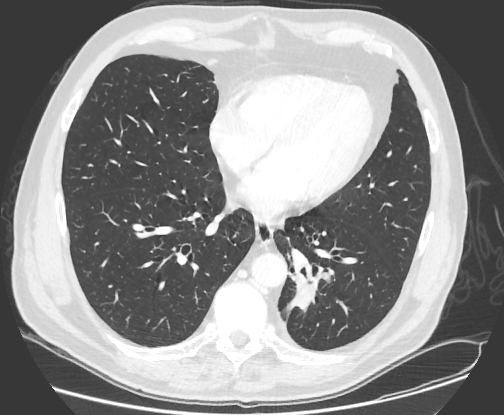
CT of the lungs with intravenous contrast, transverse slice, lung window (level -600, width 1500 HU).
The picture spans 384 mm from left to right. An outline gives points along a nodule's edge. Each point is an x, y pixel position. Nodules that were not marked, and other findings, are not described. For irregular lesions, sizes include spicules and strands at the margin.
On this image: A solid mass is seen in the left lower lung, posteriorly; it measures about 26 by 19 mm on this slice. It is larger on the slices above. Outline: 300,275 299,276 299,291 298,295 293,302 293,305 298,305 301,308 306,308 309,301 314,295 314,283 307,284 303,276.